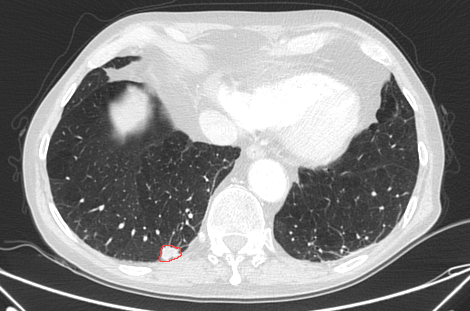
Chest CT, contrast-enhanced, transverse slice, lung window settings.
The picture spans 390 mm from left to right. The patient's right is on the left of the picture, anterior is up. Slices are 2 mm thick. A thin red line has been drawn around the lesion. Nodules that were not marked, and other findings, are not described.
On this image: A solid pulmonary nodule is seen in the right lower lobe, posterior; it measures about 1.8 x 1.3 cm on this slice.
Impression: 1.8 cm solid pulmonary nodule in the right lower lobe.